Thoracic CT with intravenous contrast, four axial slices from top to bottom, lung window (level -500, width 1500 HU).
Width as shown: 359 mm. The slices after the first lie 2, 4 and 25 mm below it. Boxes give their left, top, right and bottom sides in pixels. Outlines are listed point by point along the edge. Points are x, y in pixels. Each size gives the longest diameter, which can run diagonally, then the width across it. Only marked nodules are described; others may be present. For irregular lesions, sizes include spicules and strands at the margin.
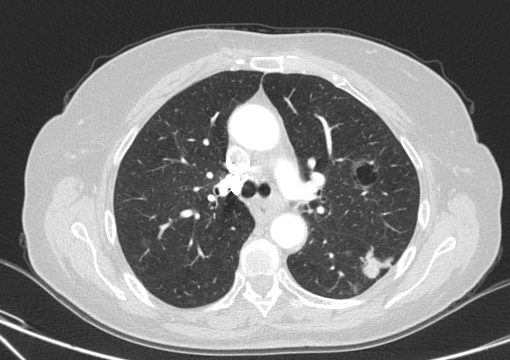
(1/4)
A solid nodule is seen in the left lung, posteriorly, against the costal pleura; it measures about 2.3 x 2.2 cm on this slice. Position: left=362, top=246, right=393, bottom=277.
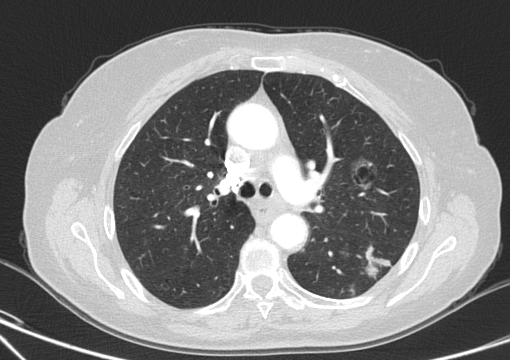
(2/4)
At this level it is about 2.5 x 2.0 cm. Its edge follows (372, 245) (366, 252) (365, 257) (368, 262) (364, 267) (364, 271) (372, 275) (376, 280) (378, 270) (374, 265) (390, 266) (391, 261) (389, 259) (372, 258).
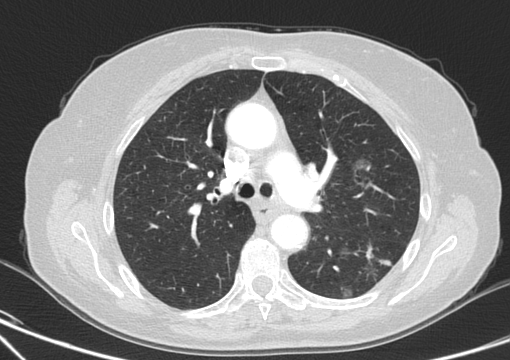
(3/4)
About 2.3 x 0.9 cm here. It is larger on the slices above. Its outline runs through (369, 243) (368, 245) (370, 248) (366, 251) (366, 256) (369, 259) (376, 257) (378, 261) (382, 264) (391, 266) (392, 264) (389, 260) (382, 260) (375, 256) (372, 252) (372, 248).
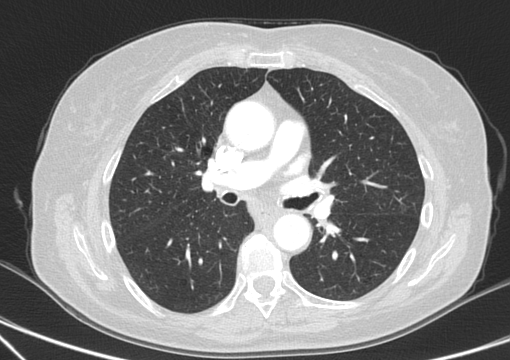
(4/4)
No nodule is recorded at this level.
IMPRESSION: Solid nodule in the left lung, up to 2.5 cm on these images.